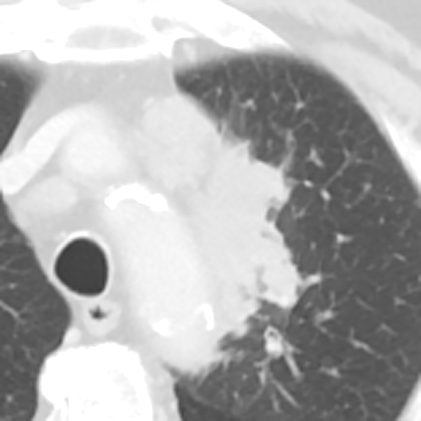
Thoracic CT, axial slice, magnified, lung window (level -600, width 1600 HU).
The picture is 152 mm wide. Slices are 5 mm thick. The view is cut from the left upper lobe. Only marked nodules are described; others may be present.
There is a solid mass in the left upper lobe, abutting the mediastinal or hilar structures, measuring about 9.1 x 4.7 cm.